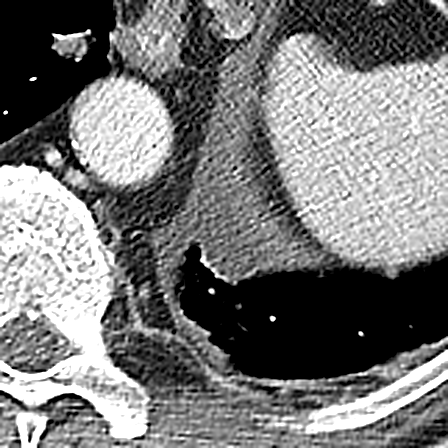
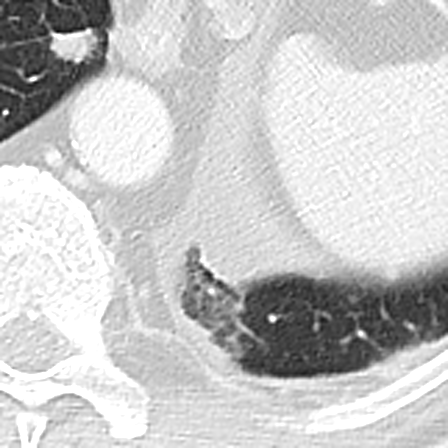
CT of the chest, transverse slice, magnified, mediastinal window, then lung window.
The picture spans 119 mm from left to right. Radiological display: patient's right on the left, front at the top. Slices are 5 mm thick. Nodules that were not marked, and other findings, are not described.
On this image: This slice shows an oval lesion of about 3.0 x 1.7 cm in the lung.
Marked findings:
3.0 cm lesion in the lung.